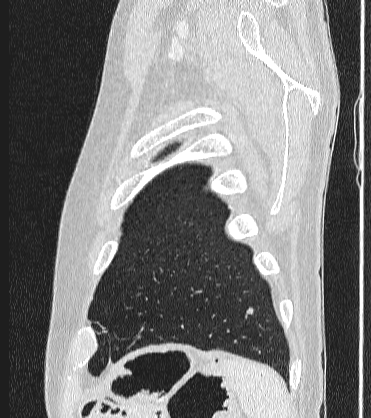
CT of the lungs, contrast-enhanced, sagittal reconstruction, lung window.
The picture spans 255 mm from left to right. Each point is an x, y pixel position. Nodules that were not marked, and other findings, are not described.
Description: Solid nodule in the lower lobe, about 5 mm. It lies at (250, 310).